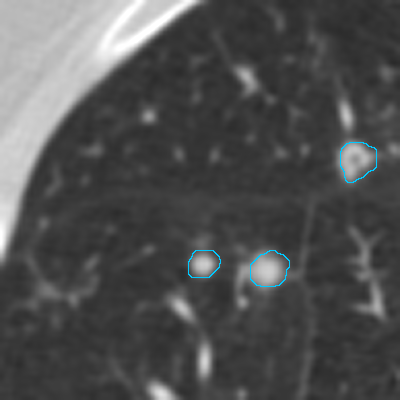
CT of the lungs, targeted transverse slice, lung window.
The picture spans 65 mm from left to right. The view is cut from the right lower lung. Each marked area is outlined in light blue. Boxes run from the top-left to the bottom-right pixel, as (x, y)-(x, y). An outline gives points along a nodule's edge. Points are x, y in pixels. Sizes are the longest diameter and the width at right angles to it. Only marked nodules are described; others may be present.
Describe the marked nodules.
Three nodules are seen on this slice. (1) Nodule, 0.5 x 0.4 cm, in the right lung, within (190, 252)-(218, 275). (2) 0.6 x 0.5 cm solid nodule in the lower zone of the right lung, outline (287, 261) (274, 252) (261, 256) (252, 265) (252, 278) (278, 283). (3) Nodule, 0.6 x 0.5 cm, in the right lung, surrounded by aerated lung, outline (373, 149) (362, 144) (343, 149) (348, 180) (374, 166).